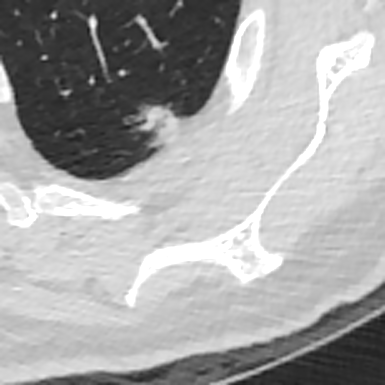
CT of the lungs, series of five magnified axial images, cranial to caudal, lung window settings.
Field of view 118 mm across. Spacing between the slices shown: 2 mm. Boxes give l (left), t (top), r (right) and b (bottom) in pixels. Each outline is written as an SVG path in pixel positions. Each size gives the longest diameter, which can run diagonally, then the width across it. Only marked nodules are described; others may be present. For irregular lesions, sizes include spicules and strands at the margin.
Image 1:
A nodule is seen in the lung, abutting the pleura; it measures about 21 by 14 mm on this slice. Position: l=126, t=105, r=193, b=149.
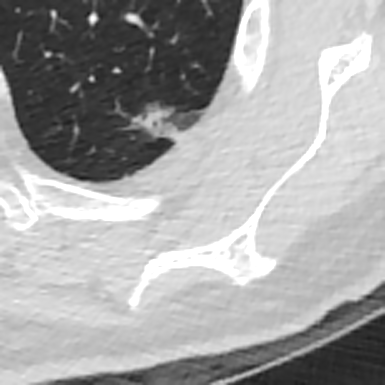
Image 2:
A nodule is seen in the lung, against the costal pleura; it measures about 22 by 13 mm on this slice. Location on the image: l=133, t=103, r=204, b=143.
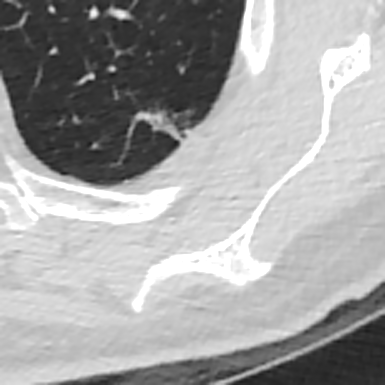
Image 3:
There is a nodule in the lung, measuring about 18 by 11 mm. Position: l=138, t=110, r=196, b=144.
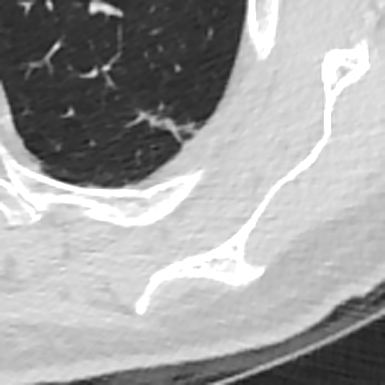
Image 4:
Cluster of touching nodules or irregular nodule in the lung, about 17 by 7 mm. It is larger on the slices above. Its edge follows M141 115L152 128L163 129L177 140L181 134L192 133L196 123L176 125L173 118L149 113Z.
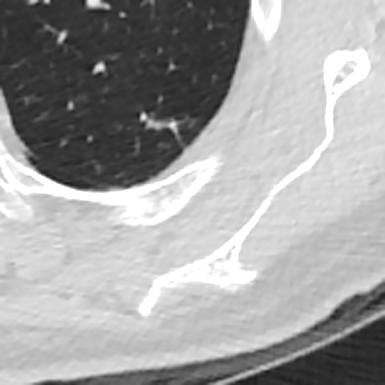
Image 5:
There is an irregular nodule or cluster of touching nodules in the lung, measuring about 13 by 7 mm. It is larger on the slices above. Its bounding box is l=140, t=113, r=179, b=134.
Conclusion: Nodule in the lung, up to 22 mm on these images.